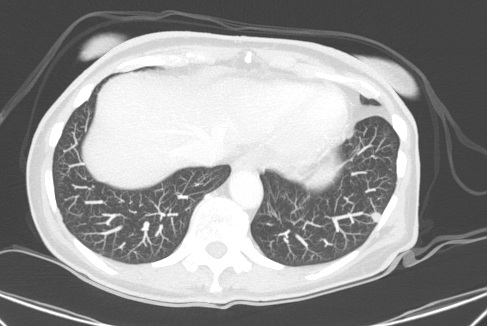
CT of the chest, contrast-enhanced, 11 mm axial MIP, lung window (level -600, width 1600 HU).
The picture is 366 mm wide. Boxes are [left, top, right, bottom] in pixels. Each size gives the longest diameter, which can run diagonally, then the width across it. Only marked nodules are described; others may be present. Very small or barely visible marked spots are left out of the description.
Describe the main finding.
A solid pulmonary nodule is seen in the left lower lobe; it measures about 1.0 x 0.9 cm on this projection.
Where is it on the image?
Its bounding box is [370, 211, 382, 224].